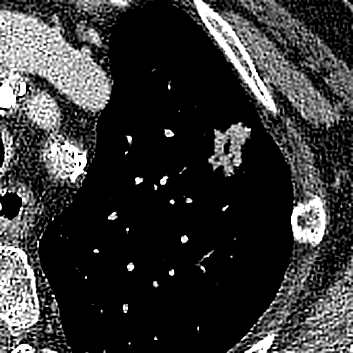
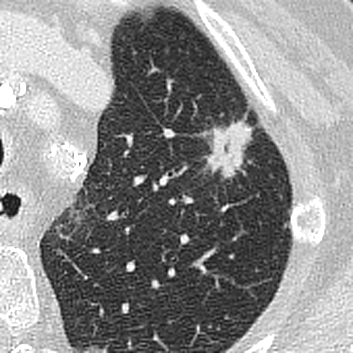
Chest CT, transverse slice, magnified, shown in a soft-tissue window and a lung window.
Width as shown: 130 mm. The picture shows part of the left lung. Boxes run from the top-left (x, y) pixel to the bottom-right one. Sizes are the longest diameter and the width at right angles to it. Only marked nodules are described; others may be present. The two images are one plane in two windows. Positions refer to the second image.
Description: Solid pulmonary nodule in the left lung, close to the pleura, about 2.3 x 1.8 cm. It is dense throughout, with no ground-glass part. It lies about 2 mm from the chest wall pleura. Location on the image: (206, 120) to (254, 180).
Conclusion: Solid pulmonary nodule in the left lung, 2.3 cm.